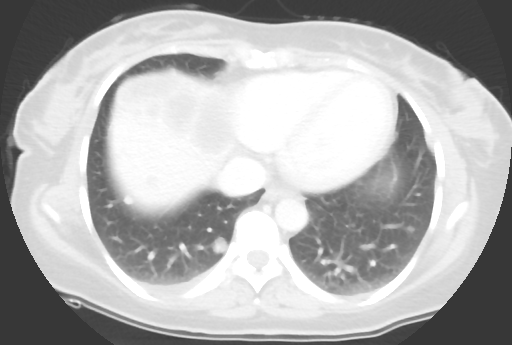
Thoracic CT with intravenous contrast, an overview slice, then enlarged views.
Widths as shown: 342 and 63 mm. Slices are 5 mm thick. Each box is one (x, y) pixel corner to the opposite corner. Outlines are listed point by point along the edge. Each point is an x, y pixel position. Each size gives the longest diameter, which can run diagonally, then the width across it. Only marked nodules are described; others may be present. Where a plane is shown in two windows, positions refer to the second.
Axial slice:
There are three pulmonary nodules on this slice. (1) Nodule, 6 mm, in the right lower zone, within (124, 196) to (132, 204). (2) 11 x 10 mm solid nodule in the right lower lobe, posterior, outline 215,240 212,244 213,249 218,252 223,252 227,247 226,239 220,238. (3) 6 mm nodule in the left lower zone, subpleural, within (407, 225) to (415, 233).
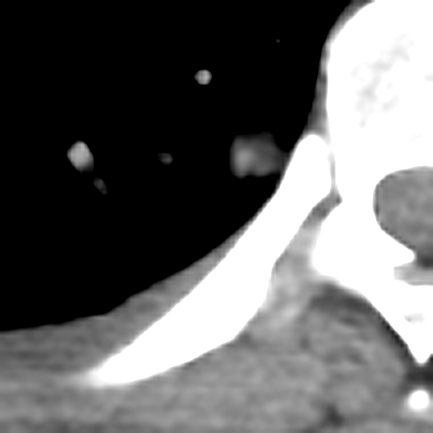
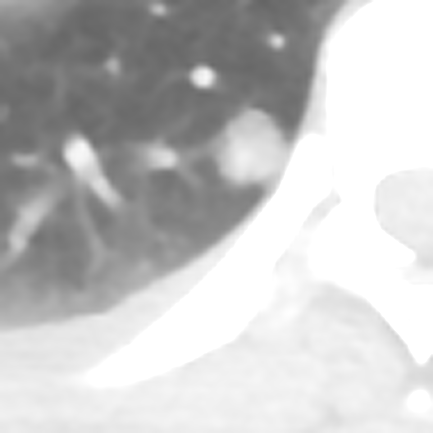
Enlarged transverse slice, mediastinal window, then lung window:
There is a solid nodule in the right lower lobe, measuring about 11 x 10 mm. Its edge follows 253,114 229,124 214,150 229,176 266,181 286,156 286,130 270,114.
Conclusion: Multiple pulmonary nodules in both lungs.